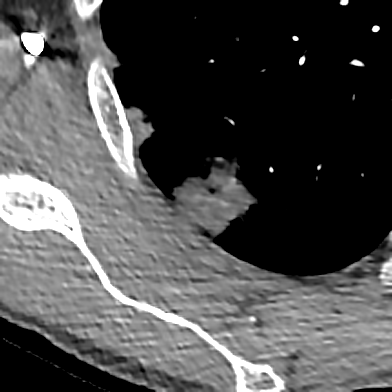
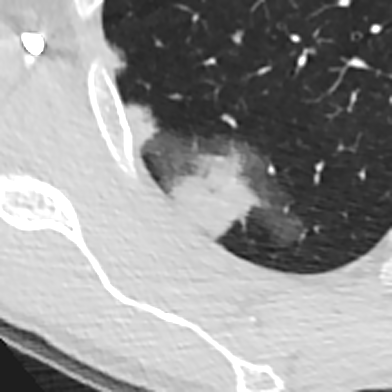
Chest CT, multiplanar views of a mass.
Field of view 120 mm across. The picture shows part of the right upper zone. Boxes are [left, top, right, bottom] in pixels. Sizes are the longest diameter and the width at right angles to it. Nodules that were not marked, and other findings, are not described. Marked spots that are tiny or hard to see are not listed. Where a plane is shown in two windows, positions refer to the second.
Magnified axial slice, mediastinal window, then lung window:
Part-solid mass in the right upper lung, in contact with the chest wall pleura, about 70 by 30 mm. The solid part measures about 28 mm. On the soft-tissue window only the solid part remains visible. Its bounding box is [123, 99, 304, 246].
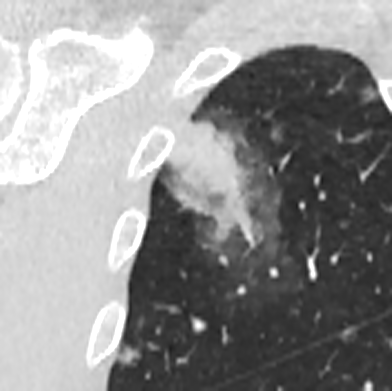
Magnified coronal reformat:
This plane shows at least four lesions. (1) Part-solid mass, 46 by 33 mm, in the upper zone of the right lung, within [157, 122, 285, 239]. (2) Nodule, 4 by 2 mm, in the right lung, within [274, 126, 281, 137]. (3) Nodule, 4 by 2 mm, in the right lung, within [343, 330, 350, 341]. (4) Nodule, 3 mm, in the right lung, within [369, 94, 376, 101].
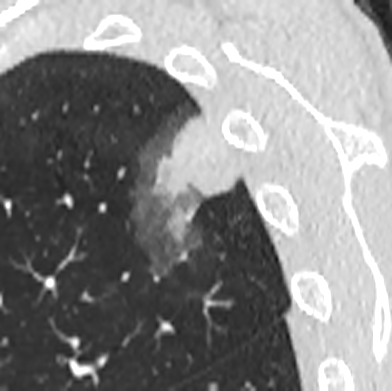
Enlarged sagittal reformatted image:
This plane shows an irregularly shaped part-solid mass of about 42 by 30 mm in the upper zone of the right lung. Its bounding box is [131, 118, 243, 239].
Summary: Multiple pulmonary lesions in the right lung.